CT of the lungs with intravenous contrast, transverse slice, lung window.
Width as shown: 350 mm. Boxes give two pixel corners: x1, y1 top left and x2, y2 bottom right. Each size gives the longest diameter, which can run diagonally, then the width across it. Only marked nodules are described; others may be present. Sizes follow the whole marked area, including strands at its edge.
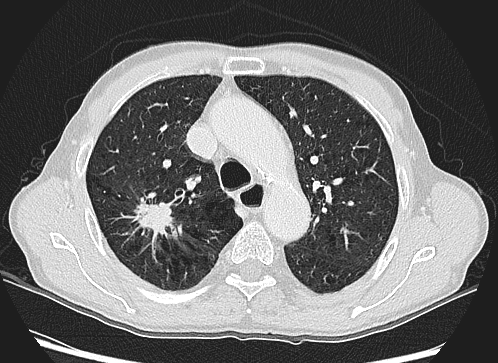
FINDINGS: Irregularly shaped solid lung nodule in the right upper lobe, surrounded by aerated lung, about 28 by 24 mm. It is dense throughout, with no ground-glass part. It lies within x1=136 y1=203 x2=171 y2=238.
Impression: 28 mm solid lung nodule in the right upper lobe.